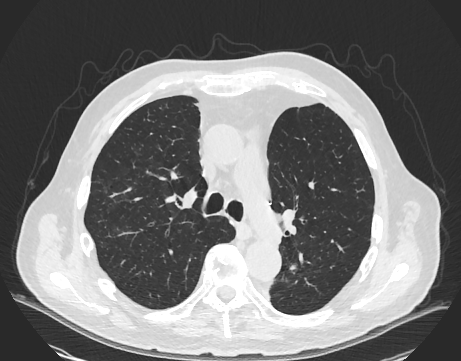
CT of the chest, non-contrast, whole-chest slice followed by magnified views.
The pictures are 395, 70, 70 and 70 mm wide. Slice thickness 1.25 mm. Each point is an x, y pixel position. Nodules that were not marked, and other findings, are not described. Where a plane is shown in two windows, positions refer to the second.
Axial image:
This slice shows a nodule of about 5 mm in the left lung, posteriorly. Location on the image: (293, 267).
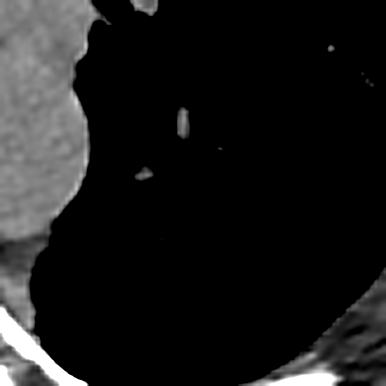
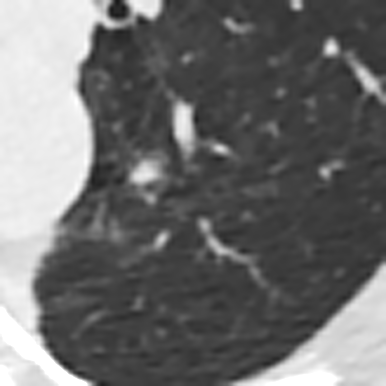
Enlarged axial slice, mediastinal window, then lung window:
A nodule is seen in the lung; it measures about 5 mm on this slice. Location on the image: (149, 172).
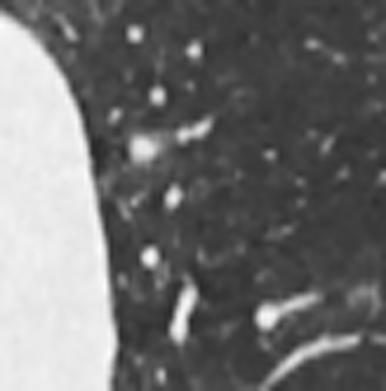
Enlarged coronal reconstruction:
There is a nodule in the lung, measuring about 5 mm. Location on the image: (146, 147).
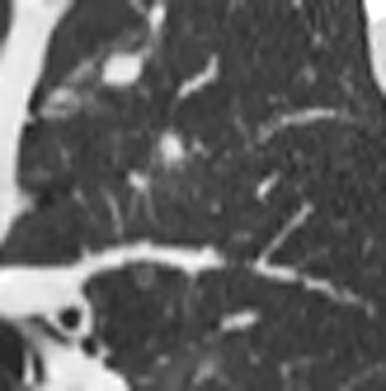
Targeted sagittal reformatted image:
Nodule in the lung, about 4 mm. Position: (173, 147).
IMPRESSION: Nodule in the left lung. It measures 5 mm on its widest slice and 4 mm from top to bottom, volume about 57 mm³.